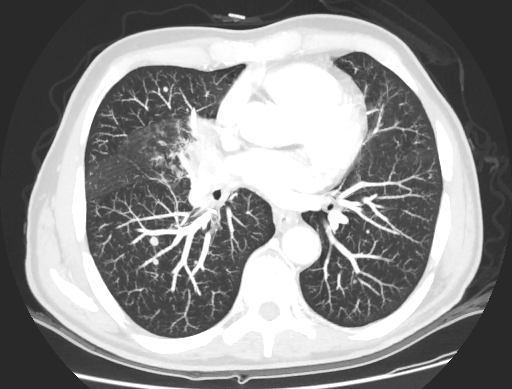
CT of the chest, axial MIP over 9 mm, lung window (level -550, width 1400 HU).
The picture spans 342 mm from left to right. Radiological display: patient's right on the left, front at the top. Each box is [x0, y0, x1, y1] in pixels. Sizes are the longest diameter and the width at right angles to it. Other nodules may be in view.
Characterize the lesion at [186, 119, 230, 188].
Solid lesion in the right lung, anterior, about 48 by 28 mm.
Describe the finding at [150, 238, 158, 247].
Solid lung nodule in the right lung, about 7 mm.